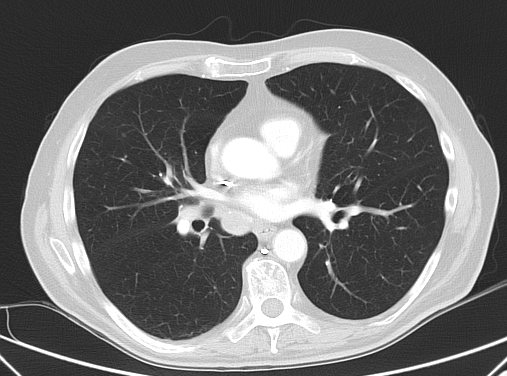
Chest CT, six axial slices from top to bottom, lung window (level -500, width 1500 HU).
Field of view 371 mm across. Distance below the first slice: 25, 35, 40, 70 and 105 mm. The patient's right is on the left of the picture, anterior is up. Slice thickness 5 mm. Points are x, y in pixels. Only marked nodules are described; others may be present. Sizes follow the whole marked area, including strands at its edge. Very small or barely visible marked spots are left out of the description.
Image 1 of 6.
No nodule is recorded at this level.
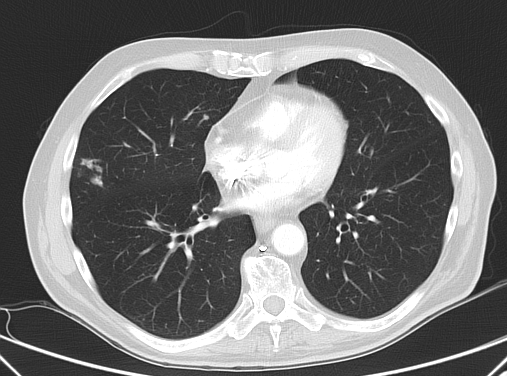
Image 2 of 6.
This slice shows a nodule of about 2.7 x 1.6 cm in the right lung, peripheral. Distance to the pleura is about 4 mm. Position: (88, 163).
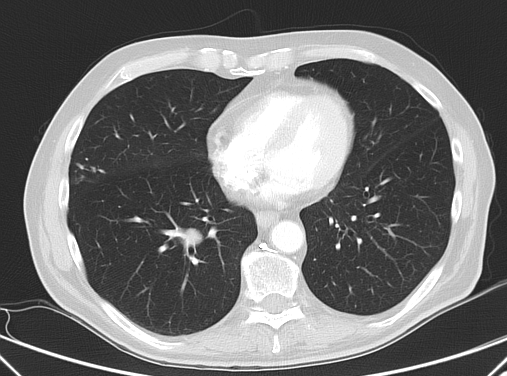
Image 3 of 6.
This slice shows at least two nodules. (1) Lesion, 1.2 x 0.5 cm, in the right lower lung, surrounded by aerated lung, at (94, 170). (2) 1.5 x 1.3 cm solid mass in the right lower lobe, at (194, 237).
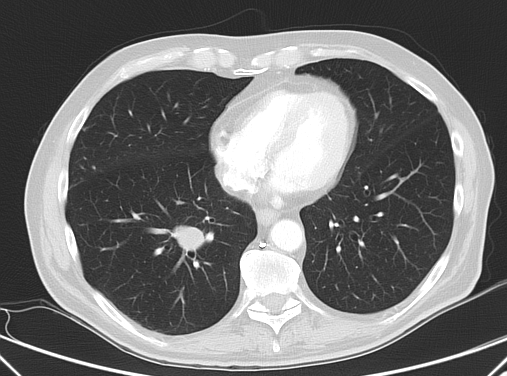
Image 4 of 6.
This slice shows two pulmonary nodules. (1) Lesion, 0.5 x 0.3 cm, in the right lower lung, at (94, 167). (2) 2.6 x 1.9 cm solid mass in the right lower lobe, at (190, 238).
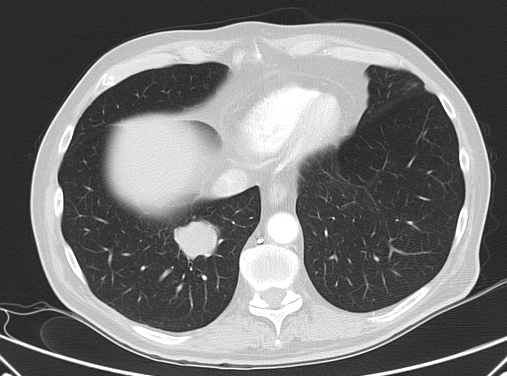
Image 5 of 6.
Solid mass in the right lower lobe, surrounded by aerated lung, about 3.4 x 3.2 cm. Location on the image: (197, 239).
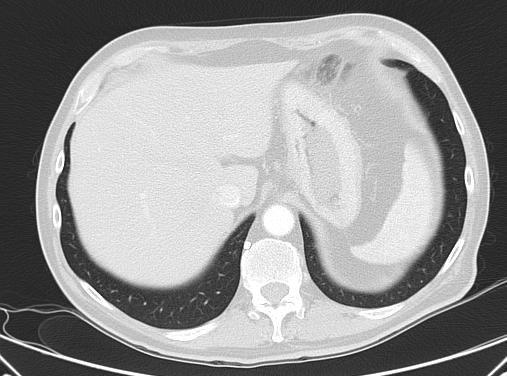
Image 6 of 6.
No nodule is marked on this slice.
Summary: These slices show three lesions in the right lung.